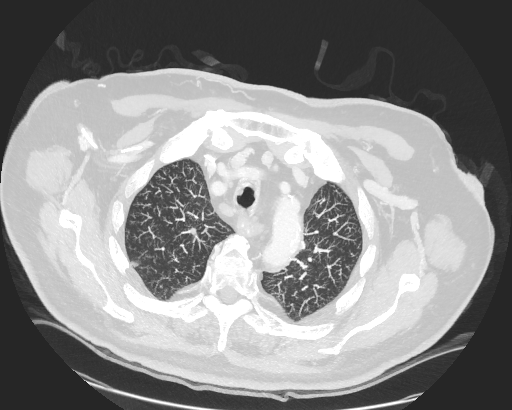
Chest CT, axial maximum intensity projection, 9 mm slab, lung window settings.
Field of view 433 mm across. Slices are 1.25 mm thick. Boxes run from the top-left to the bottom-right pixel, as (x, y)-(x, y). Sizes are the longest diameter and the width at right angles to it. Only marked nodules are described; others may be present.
FINDINGS: A nodule is seen in the upper zone of the right lung, posteriorly; it measures about 7 by 5 mm on this projection. It lies within (131, 262)-(138, 267).
Conclusion: Nodule in the upper zone of the right lung, 7 mm.